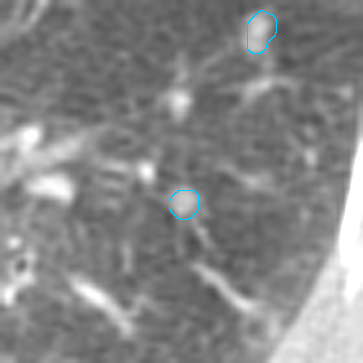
CT of the chest, transverse slice, magnified, lung window (level -600, width 1600 HU).
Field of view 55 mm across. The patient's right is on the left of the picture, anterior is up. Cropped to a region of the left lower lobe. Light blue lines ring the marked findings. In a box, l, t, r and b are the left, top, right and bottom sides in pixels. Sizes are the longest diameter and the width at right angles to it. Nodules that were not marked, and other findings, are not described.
FINDINGS: This slice shows two pulmonary nodules. (1) Pulmonary nodule, 0.4 x 0.4 cm, in the left lower lobe, away from the chest wall, within l=171, t=192, r=196, b=217. (2) Pulmonary nodule, 0.6 x 0.4 cm, in the left lung, within l=249, t=12, r=274, b=51.
Impression: Multiple pulmonary nodules, up to 0.6 cm here.